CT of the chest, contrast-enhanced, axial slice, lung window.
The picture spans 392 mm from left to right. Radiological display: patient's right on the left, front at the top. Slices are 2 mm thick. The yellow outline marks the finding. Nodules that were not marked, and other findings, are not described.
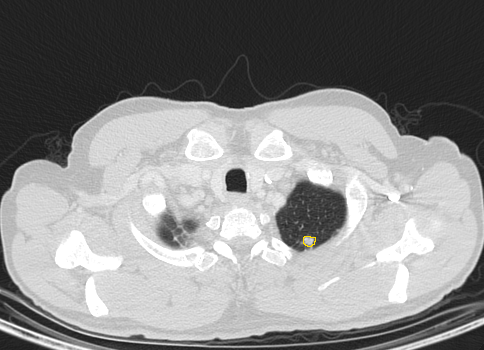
This slice shows a solid nodule of about 8 mm in the left upper lobe, posteriorly.